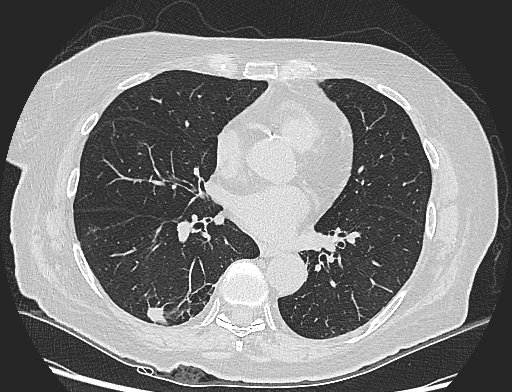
CT of the chest, series of seven axial images, cranial to caudal, lung window.
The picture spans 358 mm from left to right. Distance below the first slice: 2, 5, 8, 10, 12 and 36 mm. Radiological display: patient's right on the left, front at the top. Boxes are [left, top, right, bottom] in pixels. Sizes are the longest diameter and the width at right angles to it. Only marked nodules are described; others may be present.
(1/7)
Solid nodule in the right lung, posteriorly, about 15 by 13 mm. It lies within [148, 307, 165, 322].
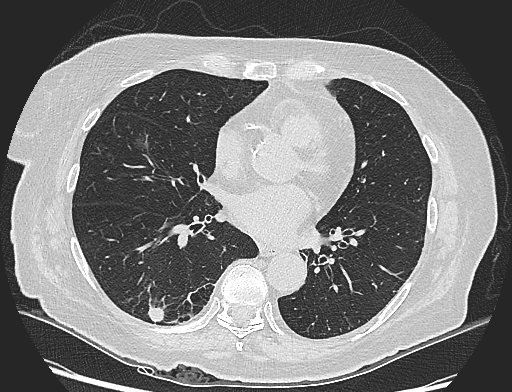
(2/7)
A solid nodule is seen in the right lung, posteriorly; it measures about 12 by 10 mm on this slice. Its bounding box is [149, 308, 163, 322].
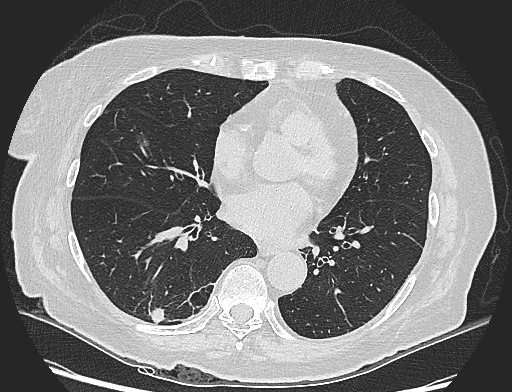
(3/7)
Solid nodule in the right lung, posterior, about 12 by 10 mm. It is dense throughout, with no ground-glass part. Position: [151, 308, 164, 323].
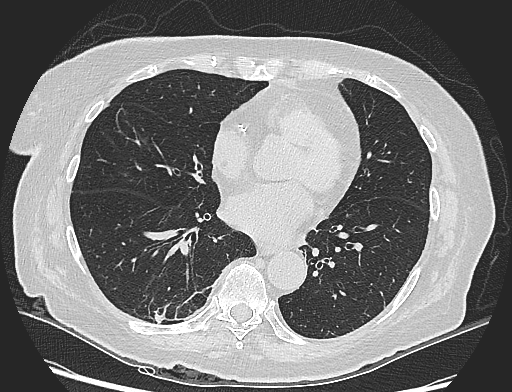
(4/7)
Solid nodule in the right lung, posterior, about 7 mm. It lies within [155, 314, 164, 322].
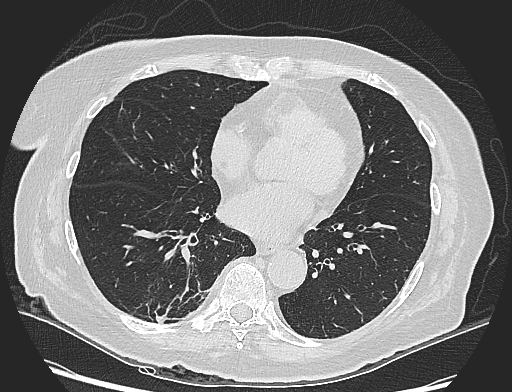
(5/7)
There is a solid nodule in the right lung, posteriorly, measuring about 7 mm. Position: [156, 315, 166, 322].
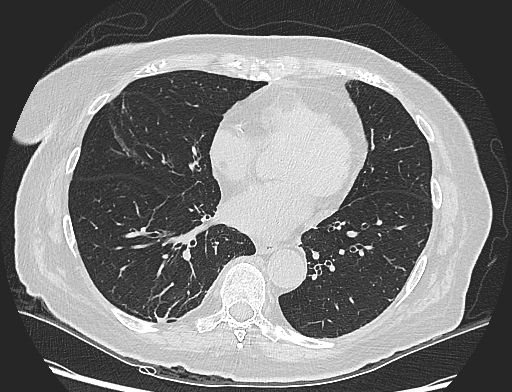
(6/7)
This slice shows a solid nodule of about 5 by 3 mm in the right lung, posteriorly. Location on the image: [158, 319, 165, 322].
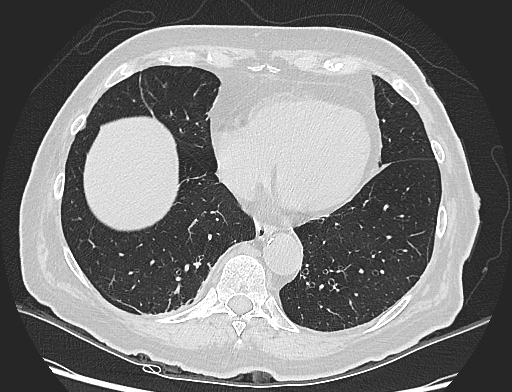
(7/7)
No nodule is recorded at this level.
Impression: Solid nodule in the right lung, up to 15 mm on these images.